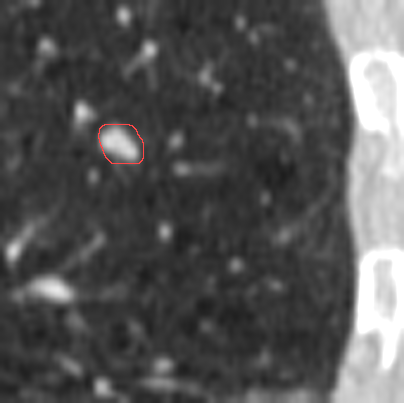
Chest CT, magnified sagittal reconstruction, lung window (level -450, width 1500 HU).
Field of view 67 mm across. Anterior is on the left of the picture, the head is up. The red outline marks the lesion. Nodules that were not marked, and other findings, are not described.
FINDINGS: There is a nodule in the lung, measuring about 8 x 6 mm.
Impression: 8 mm nodule in the lung.